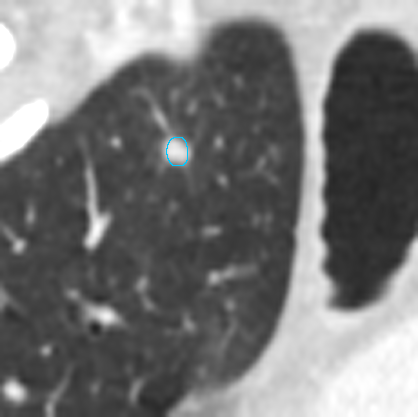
Thoracic CT, enlarged coronal reformatted image, lung window.
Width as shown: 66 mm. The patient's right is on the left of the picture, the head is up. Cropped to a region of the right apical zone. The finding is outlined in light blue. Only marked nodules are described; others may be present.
- Findings: Pulmonary nodule in the right apical lung, about 4 mm.
- Impression: Right apical lung: pulmonary nodule, 4 mm in average diameter.